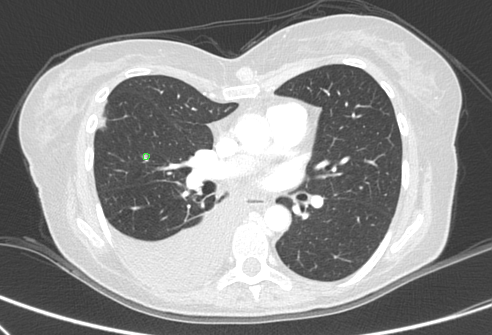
CT of the chest with intravenous contrast, transverse slice, lung window (level -600, width 1500 HU).
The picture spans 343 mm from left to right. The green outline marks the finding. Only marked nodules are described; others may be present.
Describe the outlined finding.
This slice shows a nodule of about 4 mm in the right lung, surrounded by aerated lung.